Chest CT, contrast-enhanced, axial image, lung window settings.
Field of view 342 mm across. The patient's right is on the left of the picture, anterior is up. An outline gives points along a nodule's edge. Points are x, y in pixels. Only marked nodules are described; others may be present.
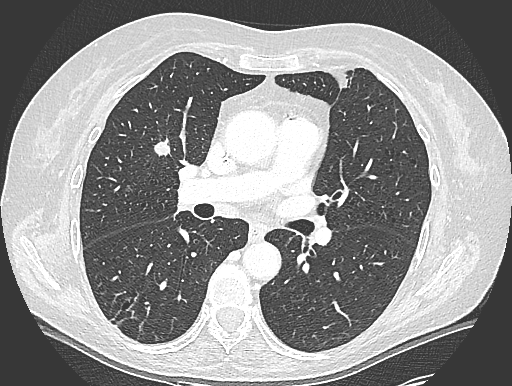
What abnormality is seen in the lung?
A solid lung nodule is seen in the right mid lung, away from the chest wall; it measures about 1.4 x 1.0 cm on this slice.
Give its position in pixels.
Its outline runs through (166, 137) (167, 138) (164, 142) (159, 143) (155, 147) (155, 150) (159, 156) (165, 156) (169, 153) (169, 146) (167, 145) (169, 141).